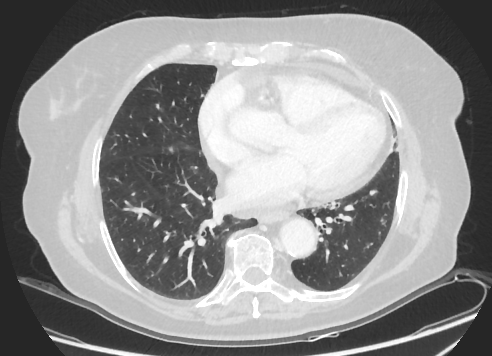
CT of the chest, contrast-enhanced, transverse slice, lung window settings.
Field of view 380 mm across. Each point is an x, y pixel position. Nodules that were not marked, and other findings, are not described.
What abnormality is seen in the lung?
This slice shows a nodule of about 0.6 x 0.4 cm in the lower zone of the right lung, surrounded by aerated lung.
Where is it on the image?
Position: (171, 150).